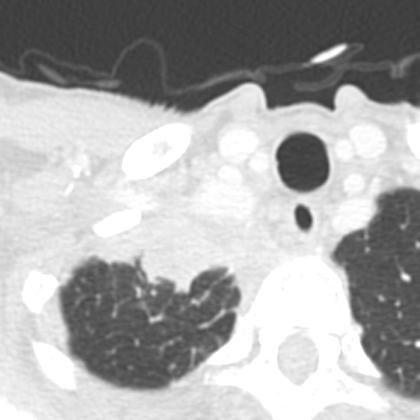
CT of the chest, eight enlarged axial slices from top to bottom, lung window.
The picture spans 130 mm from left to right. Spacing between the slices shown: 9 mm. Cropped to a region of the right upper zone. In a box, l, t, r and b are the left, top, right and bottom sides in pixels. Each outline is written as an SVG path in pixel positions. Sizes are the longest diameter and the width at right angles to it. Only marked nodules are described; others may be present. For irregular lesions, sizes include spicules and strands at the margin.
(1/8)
There is a solid lung mass in the upper zone of the right lung, measuring about 51 x 24 mm. It is larger on the slices below. Its outline runs through M230 262L220 245L152 217L126 234L85 238L65 273L87 255L135 265L144 252L151 283L165 276L187 291L199 270Z.
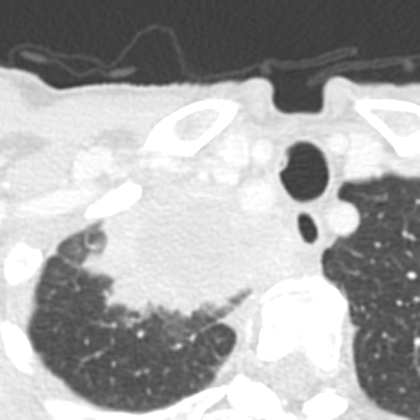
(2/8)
About 66 x 41 mm here. Its edge follows M285 220L243 214L239 191L164 186L152 201L100 226L106 249L80 266L116 279L107 306L161 305L191 317L202 302L224 306L245 287L291 271Z.
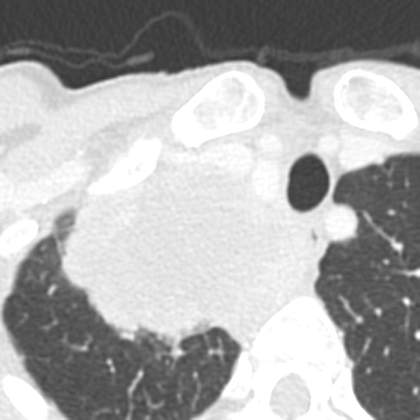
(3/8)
It measures about 76 x 58 mm on this slice. It is dense throughout, with no ground-glass part. Outline: M89 200L65 243L63 267L115 328L172 335L177 349L204 320L206 329L221 326L248 345L306 278L302 224L262 205L250 178L181 162L131 190Z.
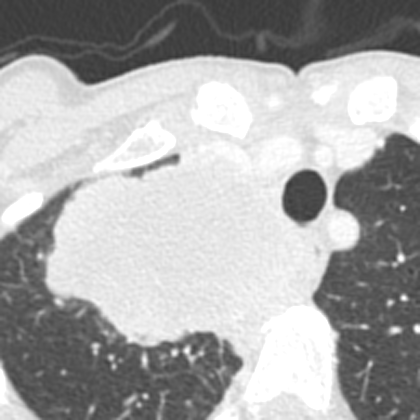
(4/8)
At this level it is about 79 x 67 mm. Its edge follows M68 205L51 287L95 303L131 341H176L193 328L251 352L263 345L261 323L295 293L300 237L276 189L223 175L199 145L171 171L104 178Z.
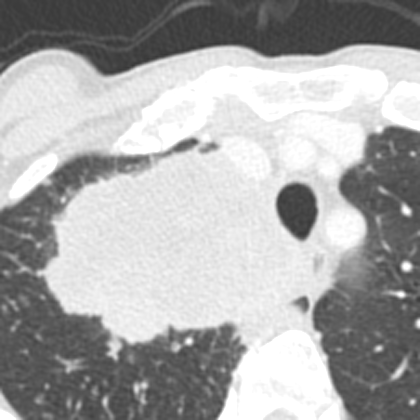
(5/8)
At this level it is about 79 x 57 mm. Outline: M298 246L256 180L222 152H189L136 180L88 186L58 227L63 258L46 276L68 313L104 315L116 337L150 341L169 322L256 326L293 287Z.
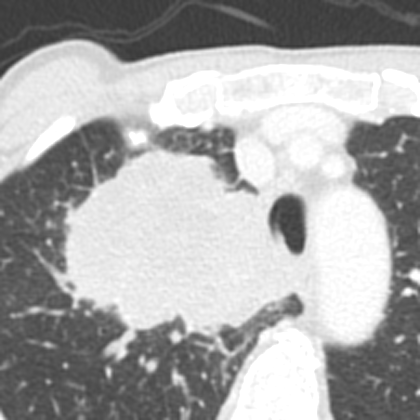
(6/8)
At this level it is about 78 x 59 mm. Its outline runs through M56 277L75 281V298L119 304L124 341L178 315L191 332L234 326L306 282L270 243L256 199L224 195L206 158L161 152L69 216L71 274Z.
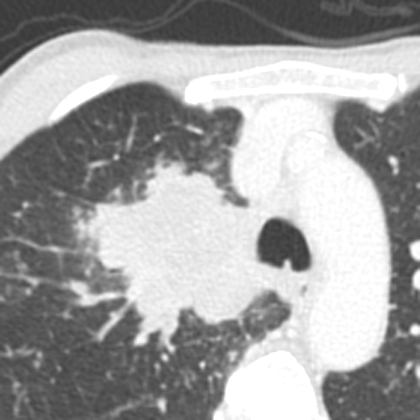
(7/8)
About 64 x 55 mm here. Location on the image: l=79, t=167, r=276, b=342.
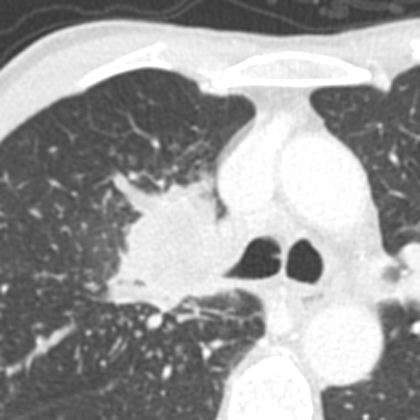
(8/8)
At this level it is about 49 x 45 mm. It is larger on the slices above. Its edge follows M117 178L145 217L110 285L115 297L168 309L189 296L228 291L218 276L241 250L246 222L228 216L219 230L195 184L172 186L160 201Z.
Impression: Solid lung mass in the upper zone of the right lung, up to 79 mm on these images.